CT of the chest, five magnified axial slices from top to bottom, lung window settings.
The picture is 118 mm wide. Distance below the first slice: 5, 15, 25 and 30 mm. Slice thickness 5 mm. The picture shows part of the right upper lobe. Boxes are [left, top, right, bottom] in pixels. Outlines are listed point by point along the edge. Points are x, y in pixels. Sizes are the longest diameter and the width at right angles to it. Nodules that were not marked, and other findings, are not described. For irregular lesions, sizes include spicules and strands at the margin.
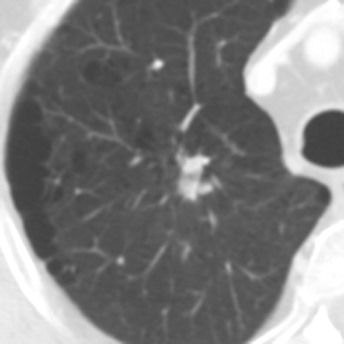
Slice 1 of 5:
Solid mass in the right upper lobe, about 16 x 13 mm. Location on the image: [177, 157, 212, 200].
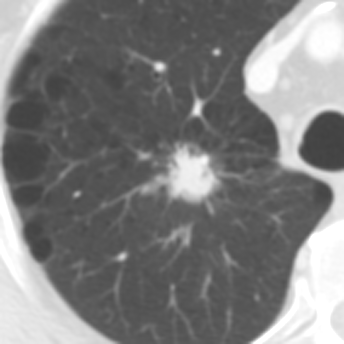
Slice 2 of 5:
It measures about 17 x 16 mm on this slice. It lies within [172, 155, 215, 198].
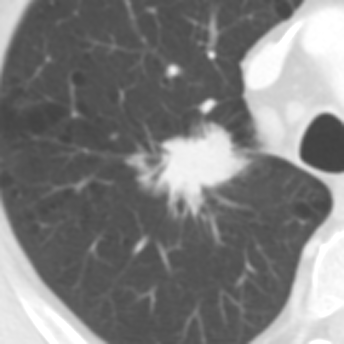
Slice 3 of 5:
About 27 x 20 mm here. It is of uniform soft-tissue density and hides the vessels within it. It lies within [162, 132, 239, 195].
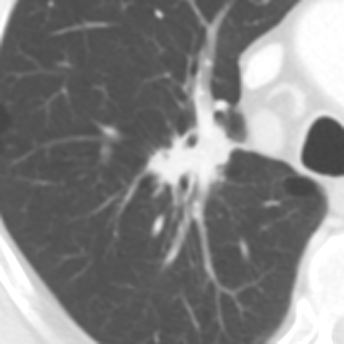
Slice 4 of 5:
The mass measures about 35 x 26 mm here. Its edge follows 200,86 198,144 175,141 166,159 158,153 150,164 173,183 187,171 205,185 233,146 212,124.
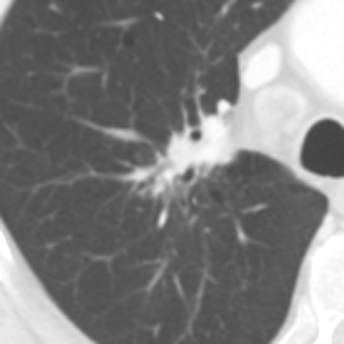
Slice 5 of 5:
At this level it is about 14 x 10 mm. It lies within [171, 134, 200, 173].
Summary: Solid mass in the right upper lobe, up to 35 mm on these images.